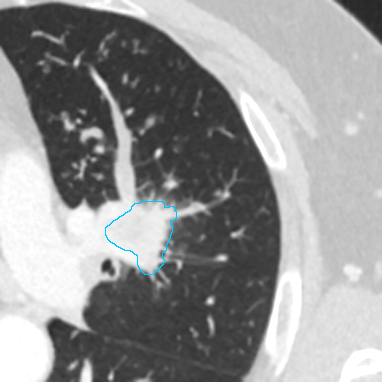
Chest CT, magnified axial slice, lung window.
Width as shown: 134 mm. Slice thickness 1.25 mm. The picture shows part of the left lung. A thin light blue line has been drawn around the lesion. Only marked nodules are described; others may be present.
FINDINGS: Solid nodule in the left lung, about 25 by 22 mm.